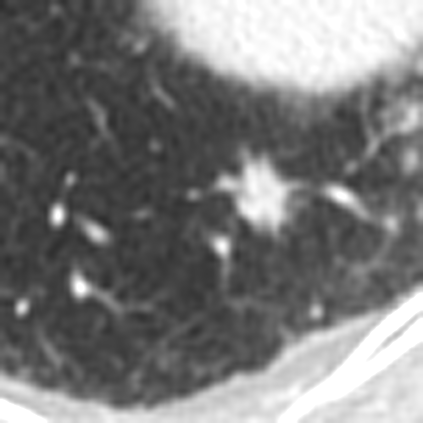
Thoracic CT, series of three magnified axial images, cranial to caudal, lung window (level -550, width 1400 HU).
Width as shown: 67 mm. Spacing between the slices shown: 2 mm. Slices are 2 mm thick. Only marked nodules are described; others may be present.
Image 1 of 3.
This slice shows a solid nodule of about 1.2 x 1.0 cm in the lung.
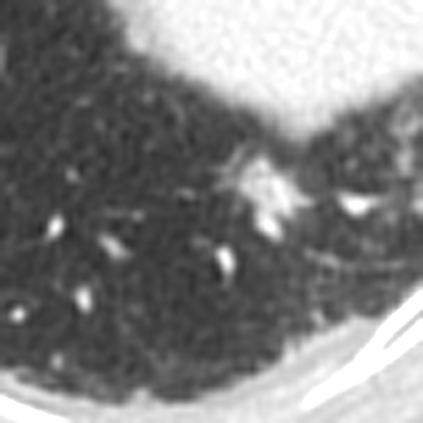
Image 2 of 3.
This slice shows a solid nodule of about 1.4 x 1.0 cm in the lung.
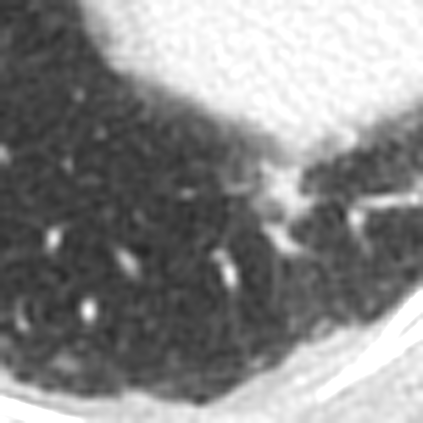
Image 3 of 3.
Solid nodule in the lung, about 1.2 x 1.0 cm.
Summary: Solid nodule in the lung, up to 1.4 cm on these images.